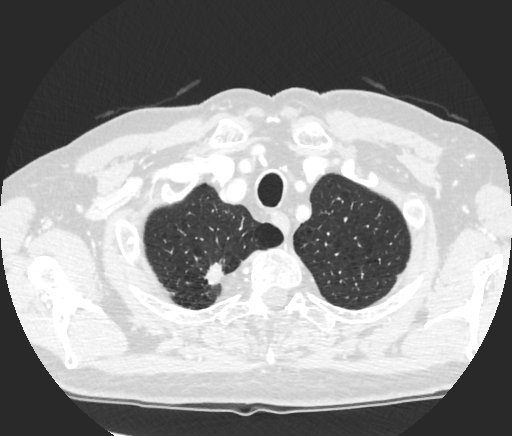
Thoracic CT, contrast-enhanced, axial image, lung window.
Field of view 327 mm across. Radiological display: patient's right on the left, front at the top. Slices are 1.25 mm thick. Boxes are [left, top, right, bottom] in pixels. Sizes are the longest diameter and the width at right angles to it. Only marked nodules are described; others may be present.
Findings: This slice shows a solid nodule of about 15 x 11 mm in the right upper lobe, posterior. It is dense throughout, with no ground-glass part. Its bounding box is [205, 263, 224, 284].
Impression: Solid nodule in the right upper lobe, 15 mm.